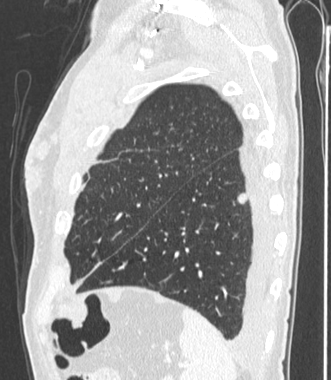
CT of the chest with intravenous contrast, sagittal reconstruction, lung window.
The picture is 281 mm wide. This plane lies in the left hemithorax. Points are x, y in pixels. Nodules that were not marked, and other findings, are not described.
On this image: Solid lung nodule in the left mid zone, posteriorly, about 10 x 9 mm. It is dense throughout, with no ground-glass part. Location on the image: (242, 198).
Conclusion: Mid zone of the left lung: solid lung nodule, 10 mm.